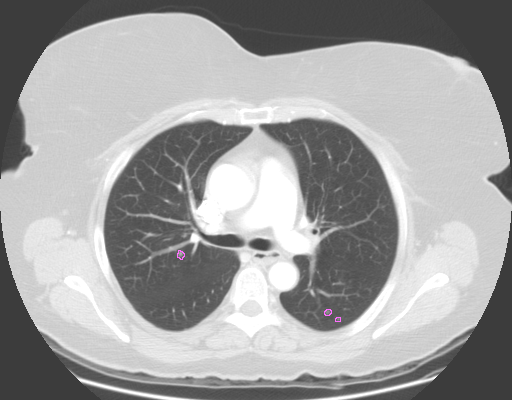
Chest CT, contrast-enhanced, transverse slice, lung window.
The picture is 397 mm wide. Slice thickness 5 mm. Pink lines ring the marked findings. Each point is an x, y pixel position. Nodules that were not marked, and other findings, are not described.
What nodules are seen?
This slice shows three pulmonary nodules. (1) 6 x 4 mm lung nodule in the right lung, away from the chest wall, at (180, 254). (2) Lung nodule, 5 mm, in the left lung, posteriorly, at (327, 312). (3) 3 mm lung nodule in the left lung, posteriorly, peripheral, at (338, 319).